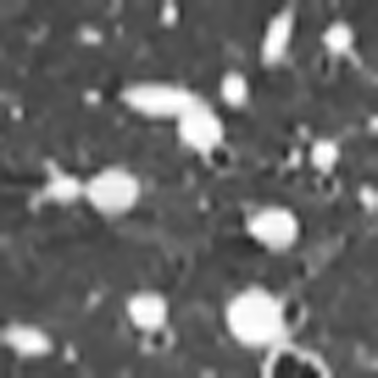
CT of the lungs, coronal reformatted image, magnified, lung window (level -550, width 1400 HU).
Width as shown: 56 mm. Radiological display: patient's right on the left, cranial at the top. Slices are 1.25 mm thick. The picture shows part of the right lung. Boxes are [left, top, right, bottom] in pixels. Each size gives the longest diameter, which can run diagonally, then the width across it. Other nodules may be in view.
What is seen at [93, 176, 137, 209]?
Solid pulmonary nodule in the right lung, about 7 x 5 mm.